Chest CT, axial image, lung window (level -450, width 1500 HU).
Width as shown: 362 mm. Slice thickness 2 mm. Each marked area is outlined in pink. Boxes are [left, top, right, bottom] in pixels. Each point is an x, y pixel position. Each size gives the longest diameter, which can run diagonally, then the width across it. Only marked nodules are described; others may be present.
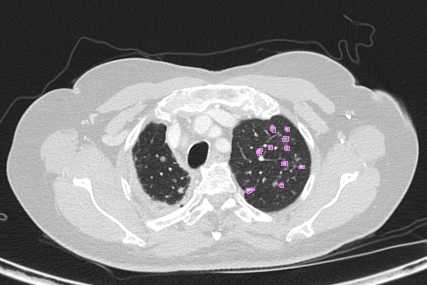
On this image: At least ten nodules are seen on this slice. (1) 5 x 3 mm nodule in the left upper zone, posterior, within [247, 189, 253, 192]. (2) Irregular nodule or cluster of touching nodules, 5 mm, in the upper zone of the left lung, surrounded by aerated lung, at (259, 150). (3) 3 mm nodule in the left upper zone, away from the chest wall, at (270, 147). (4) Nodule, 5 x 3 mm, in the left upper zone, anterior, close to the pleura, at (272, 128). (5) 2 mm nodule in the left upper lung, posterior, at (281, 185). (6) Nodule, 4 mm, in the left upper lung, surrounded by aerated lung, at (285, 163). (7) 4 mm nodule in the left upper lung, anteriorly, at (285, 138). (8) 3 mm nodule in the left upper lung, anterior, at (287, 129). (9) Nodule, 4 mm, in the left upper lung, at (287, 148). (10) Nodule, 3 mm, in the upper zone of the left lung, at (300, 166).
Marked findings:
Multiple pulmonary nodules in the left lung, up to 5 mm here.